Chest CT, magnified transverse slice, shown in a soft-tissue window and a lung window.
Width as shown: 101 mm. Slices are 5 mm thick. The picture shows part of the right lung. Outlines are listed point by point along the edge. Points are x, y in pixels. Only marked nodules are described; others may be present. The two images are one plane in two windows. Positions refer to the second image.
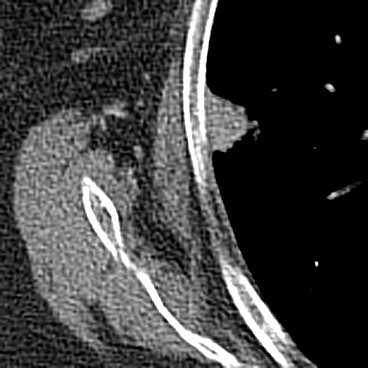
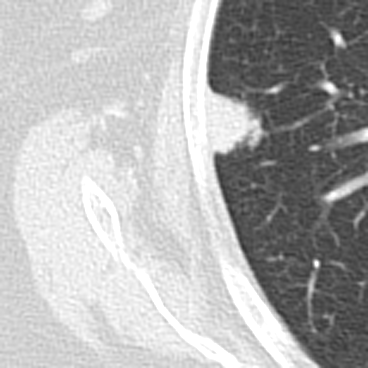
- Findings: Solid nodule in the right lung, abutting the pleura, about 2.0 x 1.7 cm.
- Appearance: It is dense throughout, with no ground-glass part.
- Position: Its outline runs through 209,91 206,96 206,135 210,155 227,157 237,150 258,145 264,137 261,119 240,101.
- Impression: Solid nodule in the right lung, 2.0 cm.